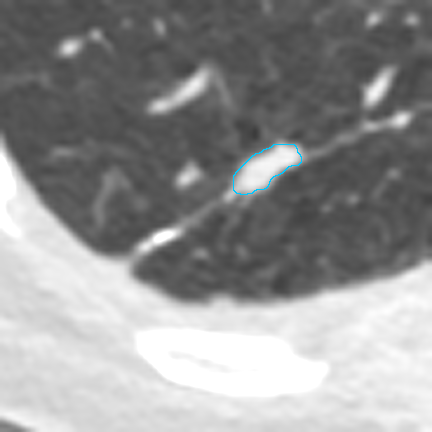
CT of the lungs, magnified axial image, lung window settings.
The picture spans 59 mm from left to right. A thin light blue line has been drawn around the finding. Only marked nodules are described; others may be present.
- Findings: There is a solid nodule in the lung, measuring about 1.0 x 0.4 cm.